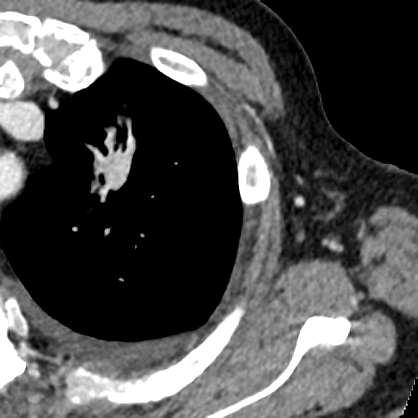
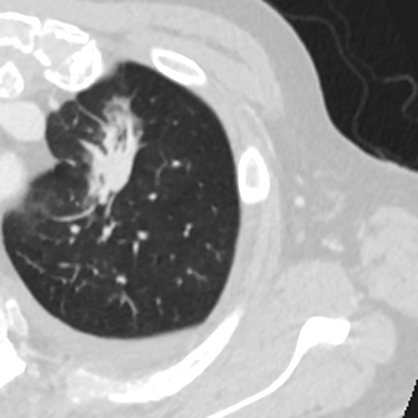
CT of the lungs, transverse slice, magnified, mediastinal window, then lung window.
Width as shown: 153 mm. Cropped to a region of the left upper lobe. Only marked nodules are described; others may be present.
This slice shows a solid mass of about 36 by 15 mm in the left upper lobe, close to the pleura. On the soft-tissue window it remains visible, about 100 HU.